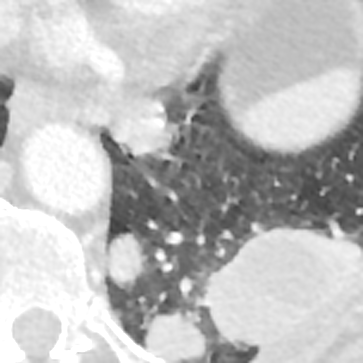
CT of the lungs, enlarged axial image, lung window settings.
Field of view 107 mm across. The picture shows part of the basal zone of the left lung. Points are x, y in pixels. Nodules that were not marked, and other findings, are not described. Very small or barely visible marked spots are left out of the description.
- Findings: At least three nodules are seen on this slice. (1) 16 by 10 mm solid lung nodule in the left basal lung, at (125, 264). (2) Solid lung nodule, 17 by 12 mm, in the left lung, at (151, 130). (3) Solid lung nodule, 20 by 14 mm, in the left lung, at (170, 337).
- Impression: Multiple pulmonary nodules, up to 20 mm here.